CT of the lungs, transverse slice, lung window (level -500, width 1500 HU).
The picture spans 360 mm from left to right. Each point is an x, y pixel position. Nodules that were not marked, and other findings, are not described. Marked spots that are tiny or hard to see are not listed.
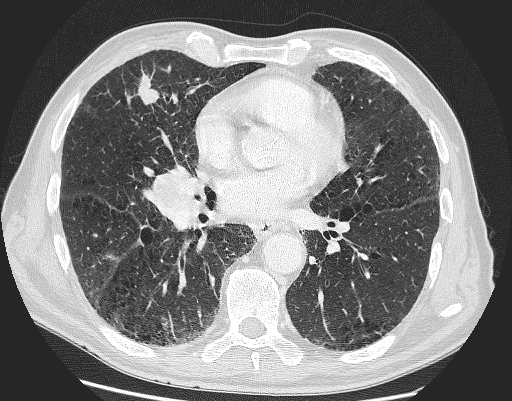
This slice shows a solid mass of about 24 x 15 mm in the right lung, anterior. It is larger on the slices above. It lies at (149, 96).